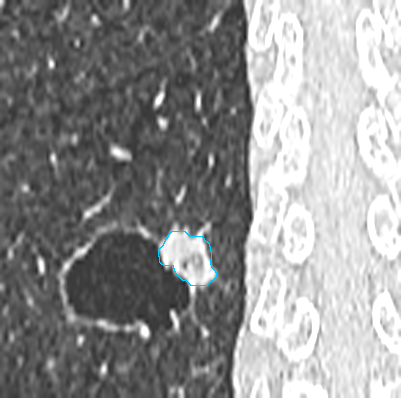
CT of the chest, enlarged coronal reconstruction, lung window (level -600, width 1600 HU).
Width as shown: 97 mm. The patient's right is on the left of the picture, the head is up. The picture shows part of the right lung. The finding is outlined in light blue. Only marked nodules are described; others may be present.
There is a solid pulmonary nodule in the right lung, measuring about 15 x 12 mm.